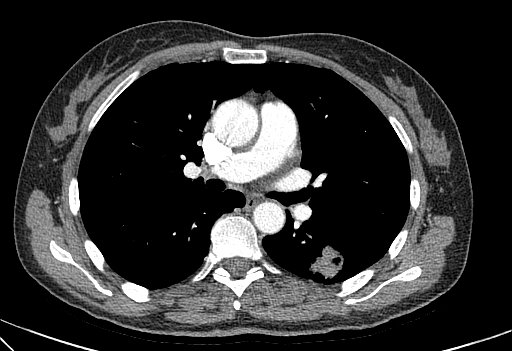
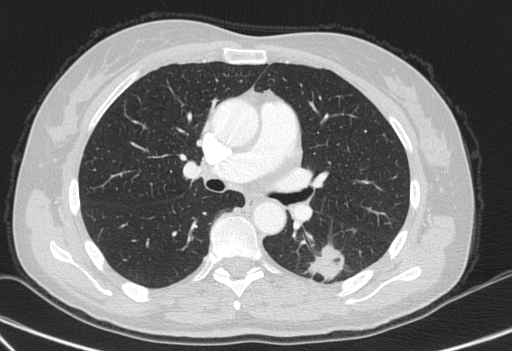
CT of the lungs, contrast-enhanced, axial image, mediastinal window, then lung window.
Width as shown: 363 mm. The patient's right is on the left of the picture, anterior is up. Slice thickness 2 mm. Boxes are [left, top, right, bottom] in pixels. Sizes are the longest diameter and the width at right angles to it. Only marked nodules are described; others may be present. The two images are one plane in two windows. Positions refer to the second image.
FINDINGS: A solid nodule is seen in the mid zone of the left lung, posterior; it measures about 28 x 26 mm on this slice. It is of uniform soft-tissue density and hides the vessels within it. On the soft-tissue window it remains visible, about 20 HU. It lies within [307, 243, 344, 281].
Impression: Mid zone of the left lung: solid nodule, 28 mm.